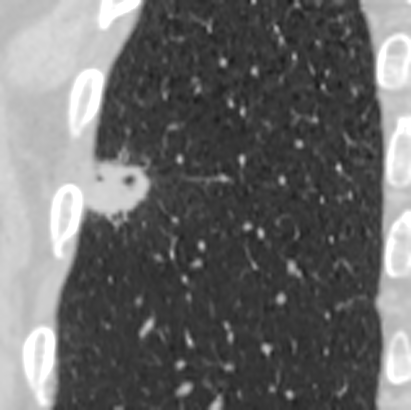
Thoracic CT, coronal reformatted image, magnified, lung window settings.
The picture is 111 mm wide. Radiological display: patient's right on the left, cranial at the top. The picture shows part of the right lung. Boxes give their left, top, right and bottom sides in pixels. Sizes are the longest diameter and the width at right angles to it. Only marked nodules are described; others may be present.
A solid pulmonary nodule is seen in the right lung; it measures about 18 x 16 mm on this plane. Position: left=87, top=163, right=150, bottom=217.